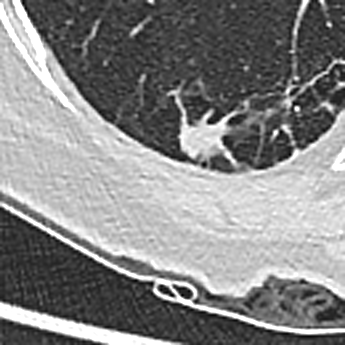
CT of the lungs, series of seven enlarged axial images, cranial to caudal, lung window.
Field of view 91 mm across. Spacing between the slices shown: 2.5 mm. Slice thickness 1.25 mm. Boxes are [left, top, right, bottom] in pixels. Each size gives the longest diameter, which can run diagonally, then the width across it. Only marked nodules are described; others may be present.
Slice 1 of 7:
This slice shows a solid nodule of about 13 x 11 mm in the lung. Position: [183, 122, 227, 158].
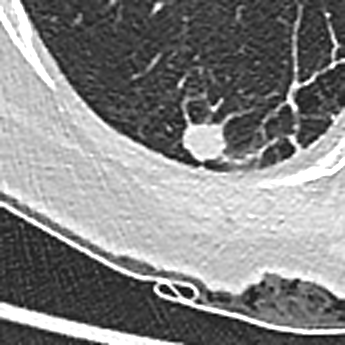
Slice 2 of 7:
A solid nodule is seen in the lung; it measures about 12 x 11 mm on this slice. It is dense throughout, with no ground-glass part. Location on the image: [183, 125, 227, 162].
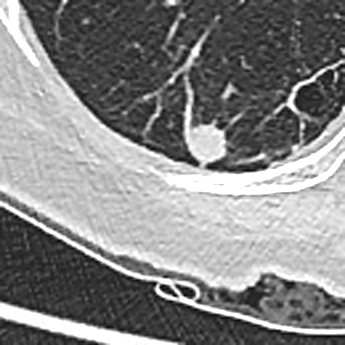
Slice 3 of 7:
This slice shows a solid nodule of about 11 x 11 mm in the lung. Its bounding box is [188, 125, 227, 164].
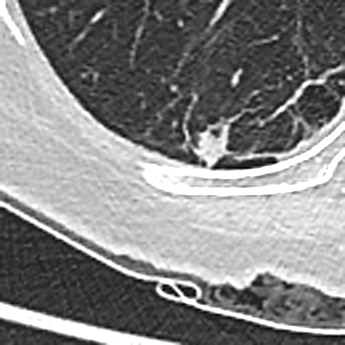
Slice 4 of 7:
A solid nodule is seen in the lung; it measures about 12 x 8 mm on this slice. Position: [197, 129, 227, 169].
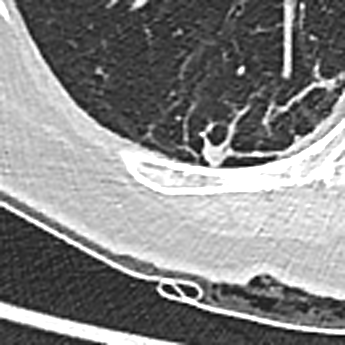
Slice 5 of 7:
There is a solid nodule in the lung, measuring about 8 mm. Location on the image: [204, 144, 230, 166].
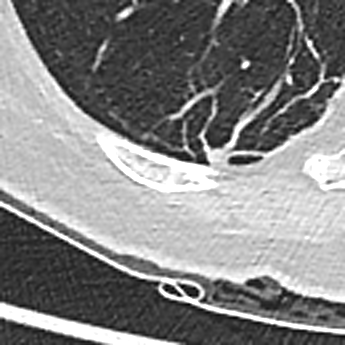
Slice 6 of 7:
Solid nodule in the lung, about 6 x 4 mm. Location on the image: [210, 151, 230, 164].
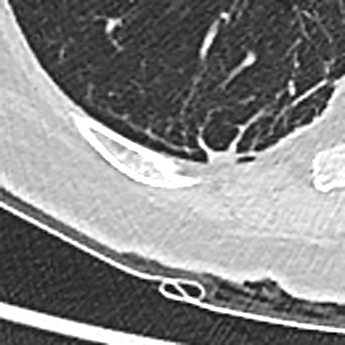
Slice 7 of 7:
There is a solid nodule in the lung, measuring about 8 x 4 mm. Its bounding box is [210, 151, 238, 164].
Summary: Solid nodule in the lung, up to 13 mm on these images.